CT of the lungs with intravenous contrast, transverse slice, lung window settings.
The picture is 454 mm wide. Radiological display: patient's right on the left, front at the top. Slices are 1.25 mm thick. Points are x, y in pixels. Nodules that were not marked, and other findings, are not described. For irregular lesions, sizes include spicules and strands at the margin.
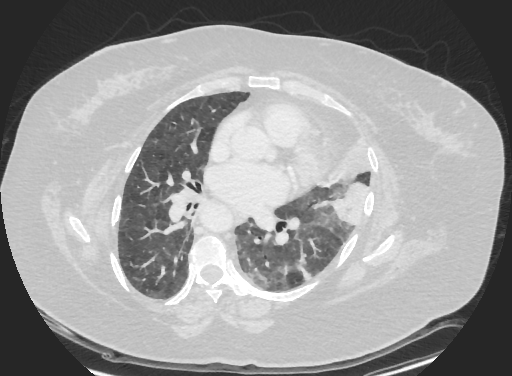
This slice shows a solid mass of about 79 by 40 mm in the left lung. Location on the image: (356, 161).